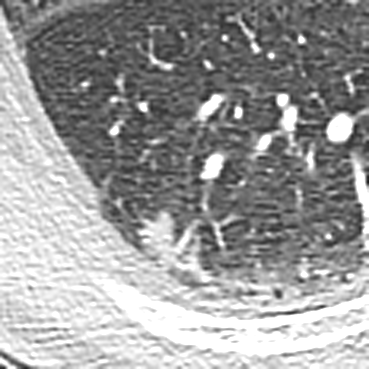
CT of the chest, axial slice, magnified, lung window.
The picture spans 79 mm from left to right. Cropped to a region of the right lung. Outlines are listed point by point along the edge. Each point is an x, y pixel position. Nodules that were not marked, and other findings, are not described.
FINDINGS: There is a solid nodule in the right lung, measuring about 11 x 10 mm. Its edge follows 157,210 134,230 134,243 158,260 169,260 177,243 177,221 166,210.